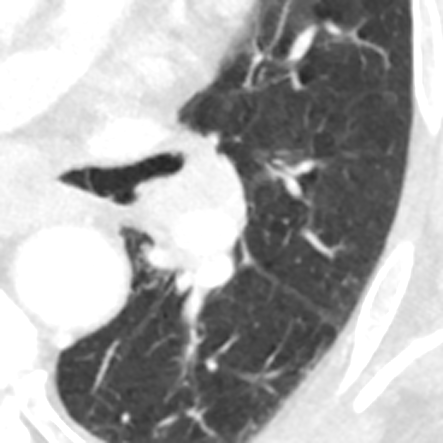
CT of the chest, seven magnified axial slices from top to bottom, lung window.
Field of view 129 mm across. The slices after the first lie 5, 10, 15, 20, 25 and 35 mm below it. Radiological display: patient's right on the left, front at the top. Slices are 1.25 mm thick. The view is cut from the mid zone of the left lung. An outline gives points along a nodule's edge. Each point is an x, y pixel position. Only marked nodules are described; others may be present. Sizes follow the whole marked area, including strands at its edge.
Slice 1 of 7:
This slice shows a solid lung mass of about 36 x 22 mm in the mid zone of the left lung. Its outline runs through 240,184 218,157 196,154 174,178 158,178 134,190 135,200 120,216 146,228 159,228 193,211 221,213 229,220 242,220.
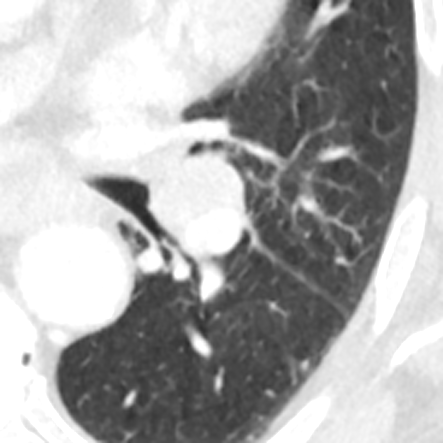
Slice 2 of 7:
A solid lung mass is seen in the mid zone of the left lung; it measures about 34 x 28 mm on this slice. Outline: 188,137 150,152 135,164 149,186 149,205 154,215 178,236 190,221 217,211 242,212 240,180 232,166 210,156 187,159 184,154 192,144.
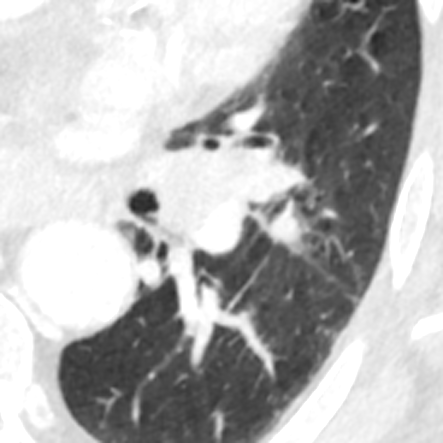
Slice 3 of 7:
This slice shows a solid lung mass of about 47 x 25 mm in the left mid lung. Its outline runs through 140,184 159,194 159,220 186,233 198,230 228,201 246,213 250,200 266,201 302,181 236,149 164,152 150,159.
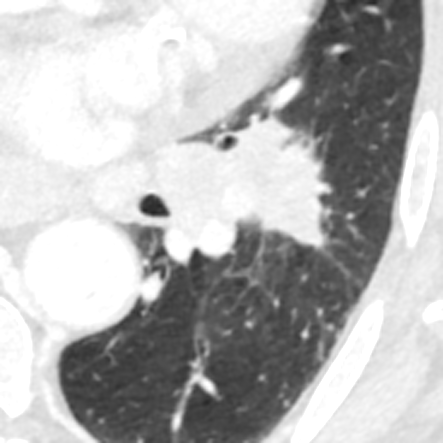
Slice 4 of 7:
There is an irregular solid lung mass in the left mid lung, against the mediastinum or hilum, measuring about 53 x 42 mm. It is dense throughout, with no ground-glass part. Outline: 317,170 299,147 281,150 288,131 256,121 233,152 171,144 154,155 173,210 162,223 196,244 213,218 233,228 257,213 266,228 315,240.
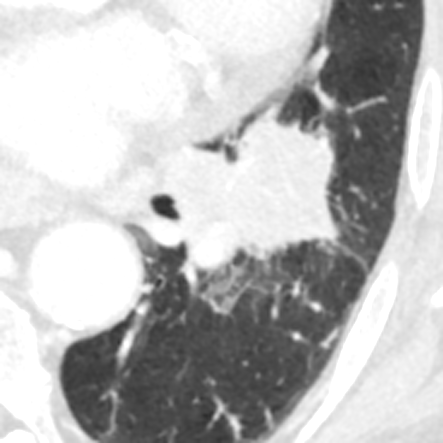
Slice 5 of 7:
There is an irregular solid lung mass in the left mid zone, abutting the mediastinal or hilar structures, measuring about 54 x 44 mm. Its outline runs through 324,143 269,117 234,166 190,149 170,154 164,184 183,213 183,239 197,245 218,223 260,249 302,235 333,237.
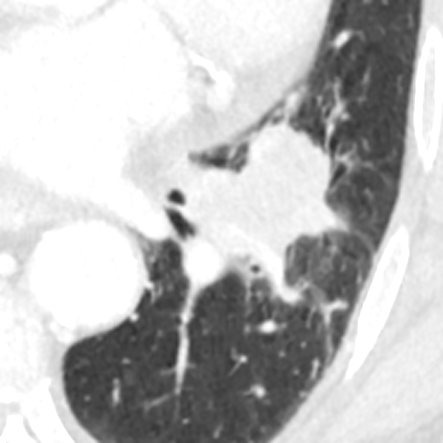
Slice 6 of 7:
There is an irregularly shaped solid lung mass in the left mid zone, abutting the mediastinal or hilar structures, measuring about 47 x 43 mm. Its outline runs through 286,125 260,134 246,173 198,169 181,179 190,196 183,210 226,256 254,257 272,273 283,268 293,236 336,224 324,205 329,160.
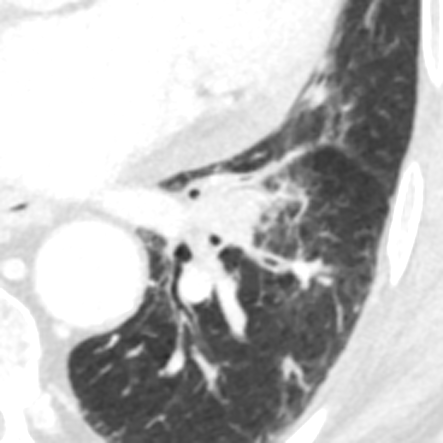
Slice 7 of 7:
This slice shows a solid lung mass of about 24 x 19 mm in the left mid zone. Outline: 201,200 193,212 198,228 205,233 219,230 231,244 244,245 246,251 252,243 254,225 272,201 261,193 215,193.
Impression: Solid lung mass in the mid zone of the left lung, up to 54 mm on these images.